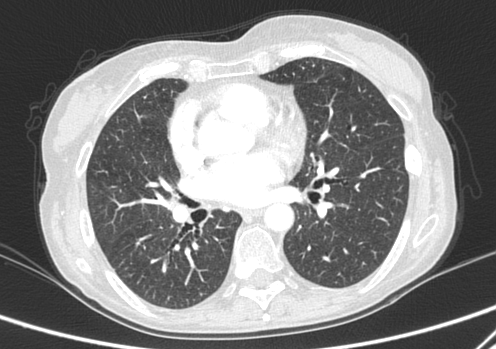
Chest CT with intravenous contrast, seven axial slices from top to bottom, lung window settings.
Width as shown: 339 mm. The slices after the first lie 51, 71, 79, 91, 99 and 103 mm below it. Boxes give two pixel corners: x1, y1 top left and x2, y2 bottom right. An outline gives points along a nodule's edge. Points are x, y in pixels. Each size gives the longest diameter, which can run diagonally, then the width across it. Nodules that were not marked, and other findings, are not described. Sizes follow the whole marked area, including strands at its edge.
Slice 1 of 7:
No marked nodule on this slice.
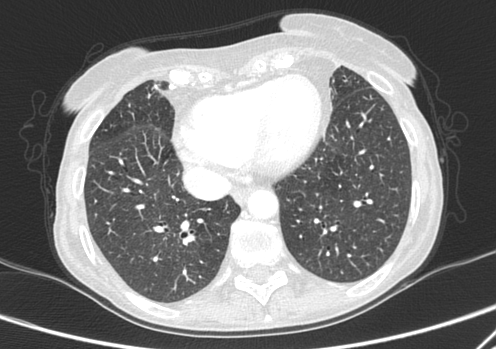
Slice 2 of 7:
No nodule is recorded at this level.
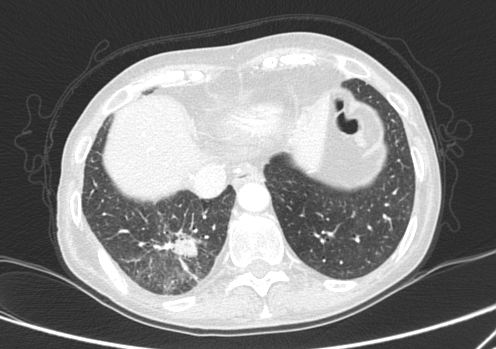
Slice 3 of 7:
A solid lesion is seen in the right basal zone, posterior; it measures about 18 by 15 mm on this slice. Location on the image: x1=175 y1=237 x2=197 y2=256.
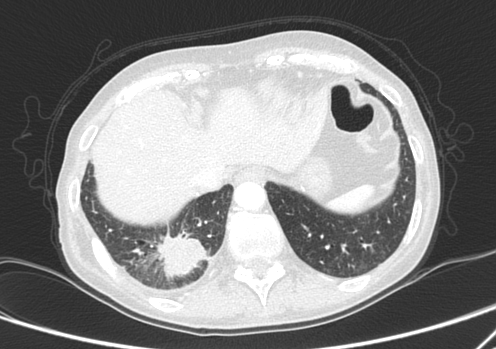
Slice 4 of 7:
Solid lesion in the right basal zone, posteriorly, about 36 by 31 mm. Position: x1=158 y1=233 x2=208 y2=276.
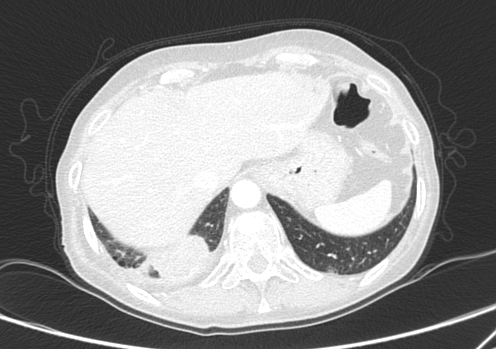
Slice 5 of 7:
A solid lesion is seen in the right basal lung, posterior; it measures about 50 by 26 mm on this slice. It is of uniform soft-tissue density and hides the vessels within it. It lies within x1=139 y1=235 x2=209 y2=278.
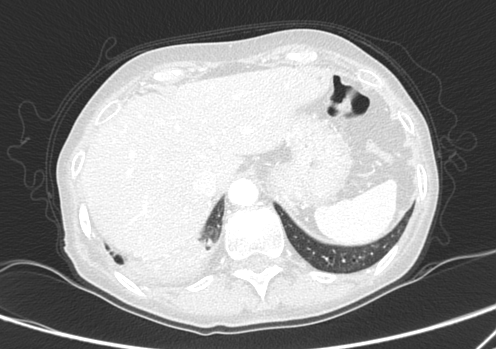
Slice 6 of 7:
Solid lesion in the basal zone of the right lung, posterior, about 70 by 28 mm. It lies within x1=120 y1=238 x2=218 y2=285.
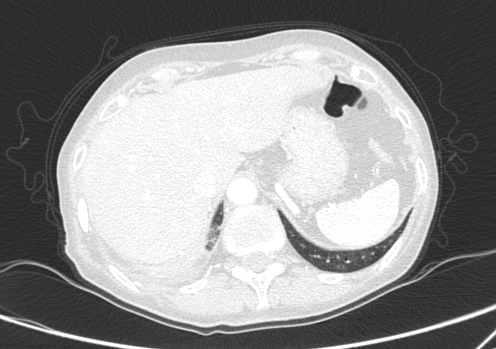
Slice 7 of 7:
Solid lesion in the right basal zone, posterior, about 58 by 23 mm. Its edge follows 209,253 201,246 189,257 169,266 140,265 130,261 127,261 126,263 135,272 144,277 161,282 174,282 190,275 206,259.
Summary: Solid lesion in the basal zone of the right lung, up to 70 mm on these images.